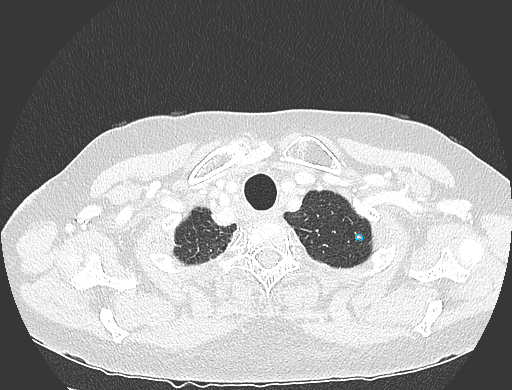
CT of the chest, axial image, lung window settings.
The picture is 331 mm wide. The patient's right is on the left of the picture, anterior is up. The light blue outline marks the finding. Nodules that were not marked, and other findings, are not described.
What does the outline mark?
Lung nodule in the left upper lung, peripheral, about 4 mm.
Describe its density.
It lies about 6 mm from the chest wall pleura.